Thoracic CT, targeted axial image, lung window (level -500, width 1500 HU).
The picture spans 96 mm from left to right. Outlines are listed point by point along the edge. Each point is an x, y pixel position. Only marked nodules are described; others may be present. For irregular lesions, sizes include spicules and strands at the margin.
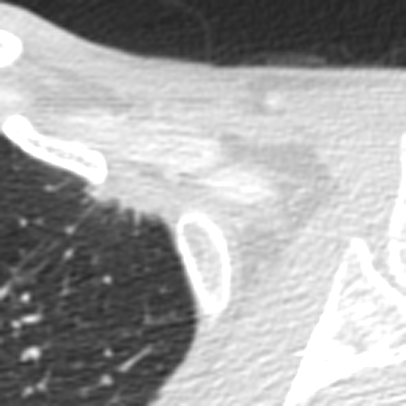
{"findings": "Elongated opacity in the lung, about 17 x 6 mm. This slice passes near its upper edge.", "position": "Its edge follows 88,188 89,194 101,203 130,210 136,222 144,216 156,215 146,202 108,186."}